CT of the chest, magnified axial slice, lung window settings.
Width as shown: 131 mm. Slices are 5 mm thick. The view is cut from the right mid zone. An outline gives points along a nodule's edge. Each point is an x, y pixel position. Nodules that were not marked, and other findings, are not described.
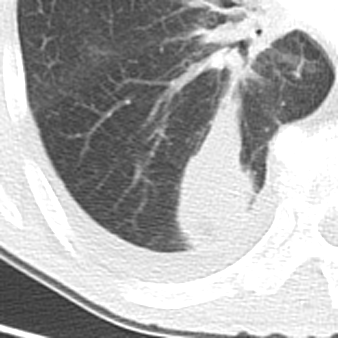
- Findings: There is a solid mass in the right mid lung, measuring about 5.8 x 3.0 cm.
- Position: Its edge follows 232,102 224,102 208,140 186,167 176,189 176,224 182,236 194,246 212,246 232,237 242,227 252,207 253,182 242,169 242,134 237,107.